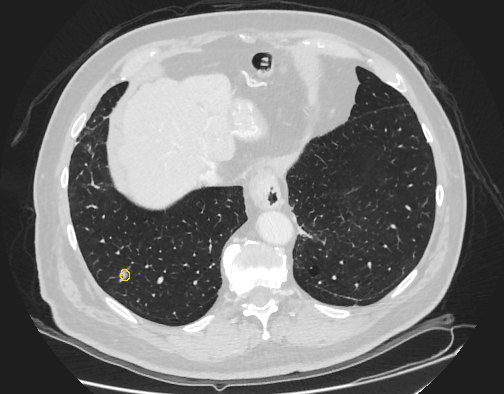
CT of the lungs with intravenous contrast, transverse slice, lung window.
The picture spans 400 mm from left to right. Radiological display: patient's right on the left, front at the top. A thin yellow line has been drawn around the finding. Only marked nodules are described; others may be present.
- Findings: This slice shows a solid nodule of about 8 by 6 mm in the right basal zone, posterior, close to the pleura.